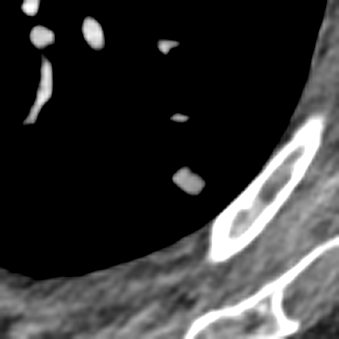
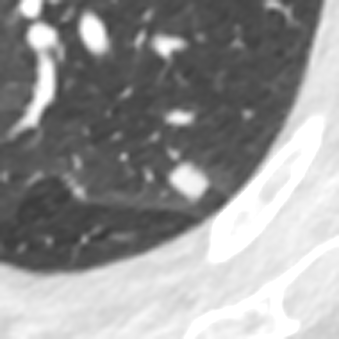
CT of the lungs, one nodule in several planes.
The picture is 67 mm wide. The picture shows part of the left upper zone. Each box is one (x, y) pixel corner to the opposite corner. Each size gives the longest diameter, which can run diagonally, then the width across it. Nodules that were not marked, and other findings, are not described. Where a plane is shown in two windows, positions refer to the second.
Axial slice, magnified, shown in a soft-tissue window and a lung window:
Solid nodule in the left upper lung, subpleural, about 8 by 5 mm. It is of uniform soft-tissue density and hides the vessels within it. Distance to the pleura is about 3 mm. Position: (171, 168) to (206, 199).
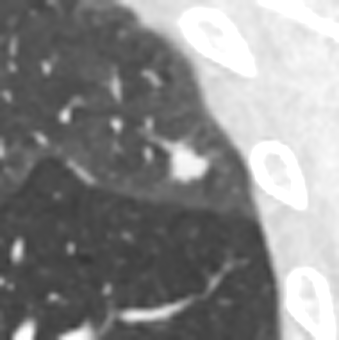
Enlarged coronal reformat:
This plane shows a round solid nodule of about 7 mm in the left upper zone. It lies within (173, 147) to (205, 177).
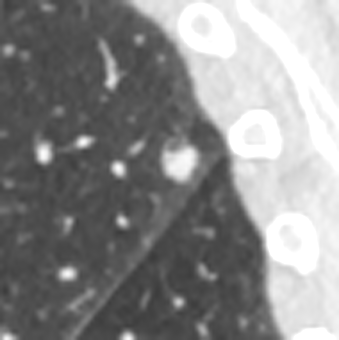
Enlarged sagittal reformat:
This plane shows a solid nodule of about 7 by 5 mm in the upper zone of the left lung. It lies within (167, 147) to (196, 177).
Summary: Solid nodule in the upper zone of the left lung. It measures 8 by 5 mm on its widest slice and 6 mm from top to bottom, volume about 130 mm³.